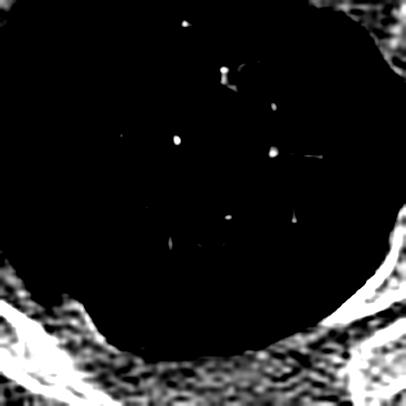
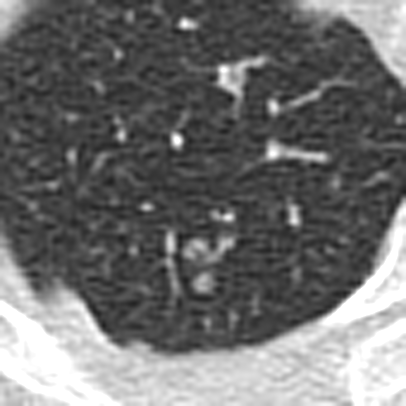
Thoracic CT, axial image, magnified, mediastinal window, then lung window.
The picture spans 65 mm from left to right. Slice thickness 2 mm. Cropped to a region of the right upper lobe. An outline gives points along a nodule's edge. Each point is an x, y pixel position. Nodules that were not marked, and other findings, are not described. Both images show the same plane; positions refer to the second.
This slice shows an irregular nodule or cluster of touching nodules of about 5 mm in the right upper lobe, close to the pleura. Distance to the pleura is about 8 mm. Outline: (235, 239) (212, 252) (208, 240) (198, 239) (187, 250) (197, 260) (210, 255) (210, 267) (191, 285) (198, 295) (209, 298) (218, 289) (219, 277) (211, 268) (223, 264) (237, 246).